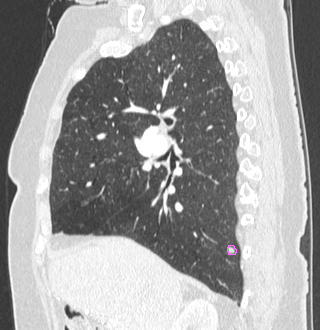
CT of the chest, sagittal reformat, lung window.
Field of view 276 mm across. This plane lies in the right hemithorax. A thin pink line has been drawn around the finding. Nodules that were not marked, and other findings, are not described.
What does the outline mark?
There is a nodule in the right lower lung, posteriorly, measuring about 8 by 6 mm.